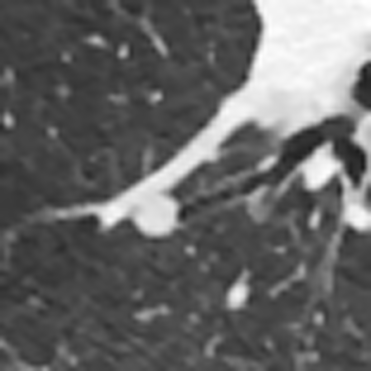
CT of the lungs, enlarged axial slice, lung window settings.
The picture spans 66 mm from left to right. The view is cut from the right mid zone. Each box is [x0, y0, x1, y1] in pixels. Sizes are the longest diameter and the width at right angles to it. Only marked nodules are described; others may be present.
Description: A solid nodule is seen in the mid zone of the right lung, surrounded by aerated lung; it measures about 0.7 x 0.6 cm on this slice. Its bounding box is [143, 200, 180, 232].